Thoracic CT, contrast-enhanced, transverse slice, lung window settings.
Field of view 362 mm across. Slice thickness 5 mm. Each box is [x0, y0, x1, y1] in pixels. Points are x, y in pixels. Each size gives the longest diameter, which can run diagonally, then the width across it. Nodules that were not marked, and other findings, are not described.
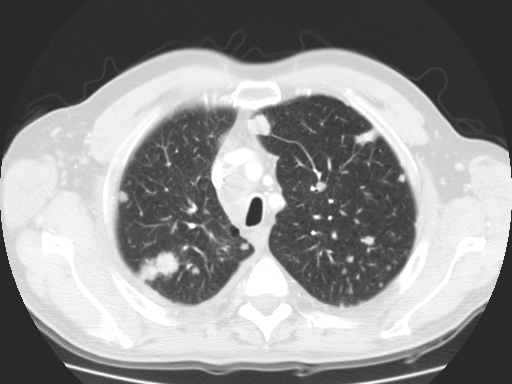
On this image: There are ten pulmonary nodules on this slice. (1) Nodule, 9 x 7 mm, in the right upper zone, in contact with the chest wall pleura, within [120, 191, 128, 202]. (2) Nodule, 30 x 18 mm, in the right upper lung, posteriorly, close to the pleura, within [139, 250, 179, 281]. (3) 7 x 4 mm nodule in the right upper zone, posteriorly, surrounded by aerated lung, within [193, 267, 199, 274]. (4) 7 x 5 mm nodule in the upper zone of the right lung, within [239, 243, 248, 250]. (5) Nodule, 9 x 7 mm, in the upper zone of the left lung, away from the chest wall, within [317, 184, 328, 191]. (6) Nodule, 5 mm, in the left upper zone, posterior, away from the chest wall, at (345, 271). (7) 4 mm nodule in the left upper lung, posteriorly, at (350, 291). (8) Nodule, 8 mm, in the left upper zone, away from the chest wall, within [365, 238, 375, 245]. (9) 3 mm nodule in the upper zone of the left lung, posterior, in contact with the chest wall pleura, at (381, 285). (10) Nodule, 4 mm, in the left upper lung, posteriorly, close to the pleura, at (389, 267).
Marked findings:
Ten pulmonary nodules in both lungs, the largest 30 mm on this slice.